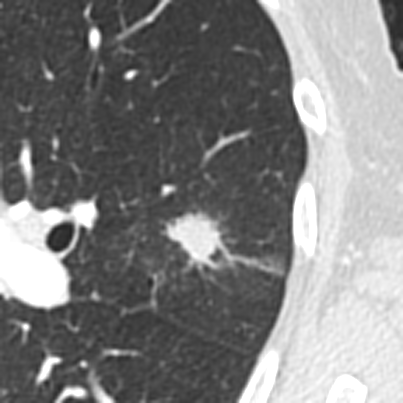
Thoracic CT, targeted transverse slice, lung window (level -550, width 1400 HU).
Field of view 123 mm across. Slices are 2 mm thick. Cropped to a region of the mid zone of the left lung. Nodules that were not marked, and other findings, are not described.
FINDINGS: This slice shows a solid nodule of about 1.7 x 1.4 cm in the mid zone of the left lung.